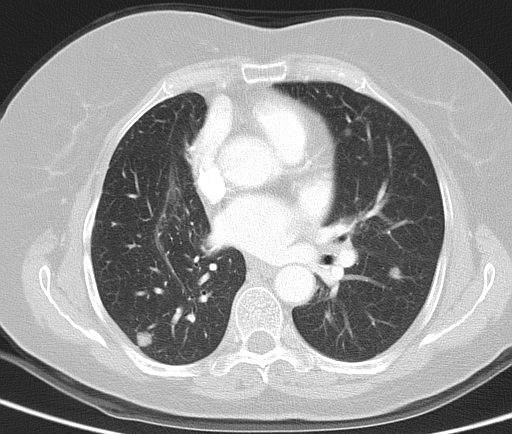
Chest CT, contrast-enhanced, axial image, lung window settings.
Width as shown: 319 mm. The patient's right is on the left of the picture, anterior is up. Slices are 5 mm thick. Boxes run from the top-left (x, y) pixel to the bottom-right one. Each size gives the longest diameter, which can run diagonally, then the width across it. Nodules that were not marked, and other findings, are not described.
FINDINGS: There are two pulmonary nodules on this slice. (1) Solid nodule, 1.1 x 1.0 cm, in the right lung, posteriorly, within (137, 332) to (152, 347). (2) Nodule, 0.9 x 0.8 cm, in the mid zone of the left lung, away from the chest wall, within (390, 268) to (401, 280).
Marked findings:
Two pulmonary nodules, one in each lung, the largest 1.1 cm on this slice.